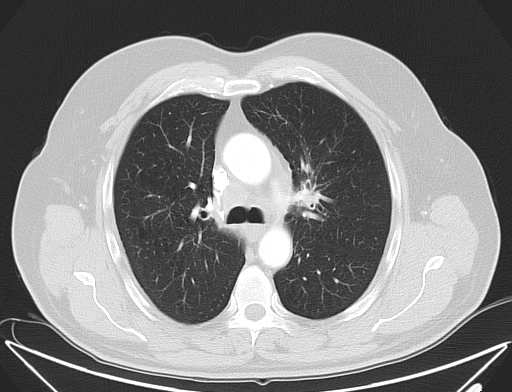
CT of the lungs with intravenous contrast, whole-chest slice followed by magnified views.
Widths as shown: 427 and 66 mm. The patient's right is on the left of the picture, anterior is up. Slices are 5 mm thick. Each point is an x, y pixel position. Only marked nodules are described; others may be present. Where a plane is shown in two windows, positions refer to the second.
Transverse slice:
This slice shows a solid nodule of about 1.2 x 0.8 cm in the left lung. It lies at (309, 199).
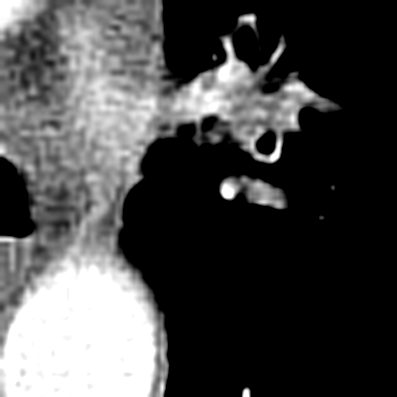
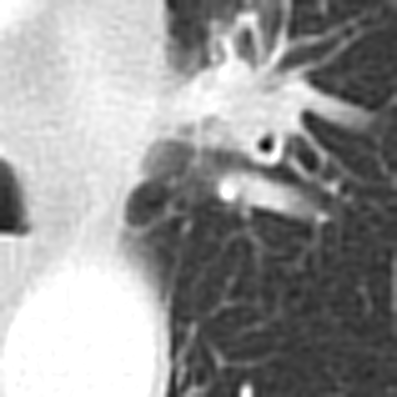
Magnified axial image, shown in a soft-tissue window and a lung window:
The nodule measures about 1.2 x 0.8 cm here. It is of uniform soft-tissue density and hides the vessels within it.
IMPRESSION: Solid nodule in the left lung, up to 1.2 cm on these images.